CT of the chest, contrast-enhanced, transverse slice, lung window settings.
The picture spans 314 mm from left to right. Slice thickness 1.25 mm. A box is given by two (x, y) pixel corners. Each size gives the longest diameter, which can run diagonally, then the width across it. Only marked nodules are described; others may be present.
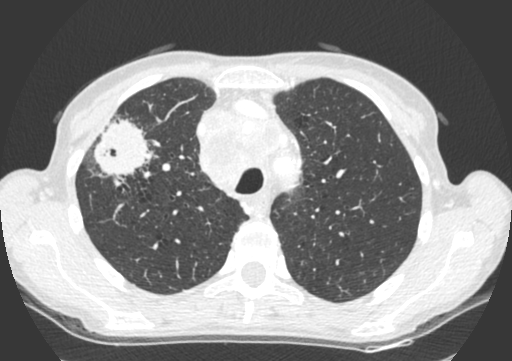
Findings: A solid lung mass is seen in the right upper lobe, in contact with the chest wall pleura; it measures about 3.5 x 3.5 cm on this slice. Location on the image: (94, 121)-(151, 178).
IMPRESSION: Solid lung mass in the right upper lobe, 3.5 cm. A lung mass over 3 cm is treated as cancer until proven otherwise and usually needs PET/CT and tissue sampling.